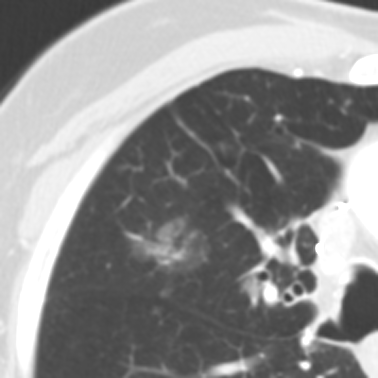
Chest CT, targeted transverse slice, lung window (level -600, width 1500 HU).
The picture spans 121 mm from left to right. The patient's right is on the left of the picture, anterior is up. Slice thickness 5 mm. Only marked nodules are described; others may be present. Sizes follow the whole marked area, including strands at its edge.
- Findings: There is an irregular nodule in the lung, surrounded by aerated lung, measuring about 2.0 x 1.3 cm.